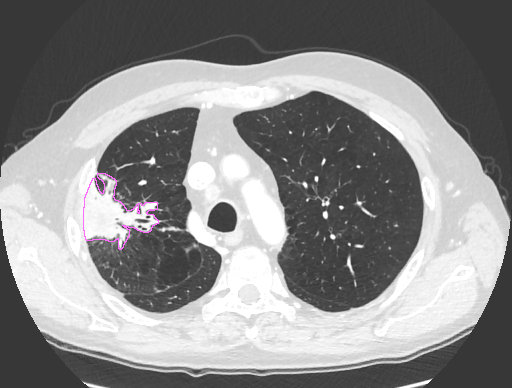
CT of the lungs, transverse slice through the upper lungs, lung window.
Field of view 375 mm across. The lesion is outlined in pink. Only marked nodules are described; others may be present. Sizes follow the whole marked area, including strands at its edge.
{"findings": "A solid lung mass is seen in the right upper lobe, against the costal pleura; it measures about 58 x 56 mm on this slice.", "appearance": "It contains a lucency, either an air bronchogram or cavitation.", "impression": "58 mm solid lung mass in the right upper lobe. A lung mass over 3 cm is treated as cancer until proven otherwise and usually needs PET/CT and tissue sampling."}